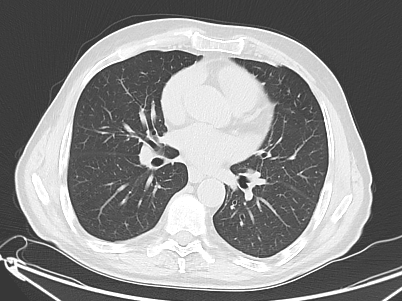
CT of the lungs, series of six axial images, cranial to caudal, lung window (level -600, width 1500 HU).
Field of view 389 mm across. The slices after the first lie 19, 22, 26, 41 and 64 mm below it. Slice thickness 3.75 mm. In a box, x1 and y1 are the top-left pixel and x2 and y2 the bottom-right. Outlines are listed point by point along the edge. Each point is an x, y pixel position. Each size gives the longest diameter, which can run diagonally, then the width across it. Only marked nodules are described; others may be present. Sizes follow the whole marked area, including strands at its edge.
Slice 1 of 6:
No nodule is recorded at this level.
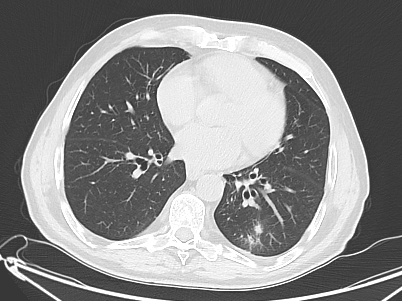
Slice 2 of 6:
Two nodules are seen on this slice. (1) 7 mm solid nodule in the left lower zone, posterior, within x1=249 y1=237 x2=255 y2=243. (2) Solid nodule, 8 mm, in the left lower lung, posteriorly, within x1=255 y1=225 x2=262 y2=233.
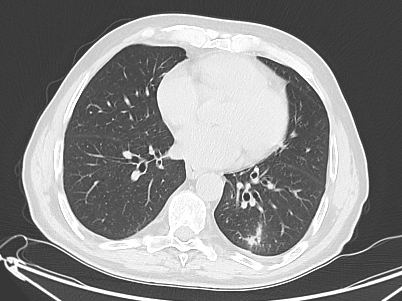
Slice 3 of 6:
A solid nodule is seen in the lower zone of the left lung, posteriorly; it measures about 24 x 9 mm on this slice. Its edge follows 262,224 260,224 258,226 257,234 250,238 249,240 249,243 252,246 253,246 254,241 261,235 260,230.
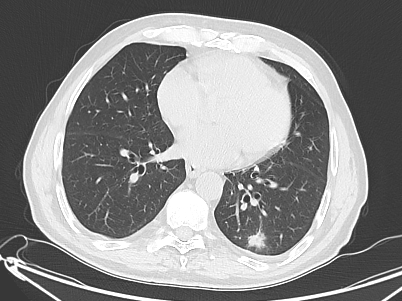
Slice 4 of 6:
Solid nodule in the left lower zone, posterior, about 20 x 14 mm. Location on the image: x1=249 y1=233 x2=265 y2=248.
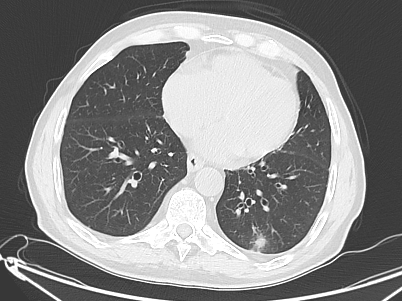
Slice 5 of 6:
This slice shows a solid nodule of about 12 x 10 mm in the left lower zone, posterior. It lies within x1=256 y1=239 x2=266 y2=248.
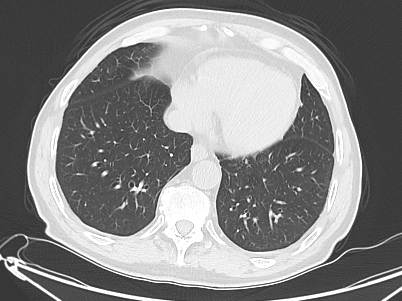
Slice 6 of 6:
No nodule is recorded at this level.
Conclusion: Multiple pulmonary nodules in the left lung.